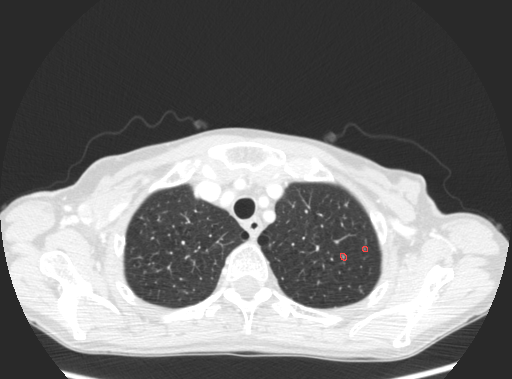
Thoracic CT, axial image, lung window.
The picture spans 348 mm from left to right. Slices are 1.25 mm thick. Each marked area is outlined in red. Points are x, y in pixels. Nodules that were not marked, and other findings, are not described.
Description: There are two pulmonary nodules on this slice. (1) Nodule, 4 mm, in the left upper lung, away from the chest wall, at (343, 256). (2) 3 mm nodule in the upper zone of the left lung, at (365, 249).
IMPRESSION: Two pulmonary nodules in the left lung, the largest 4 mm on this slice.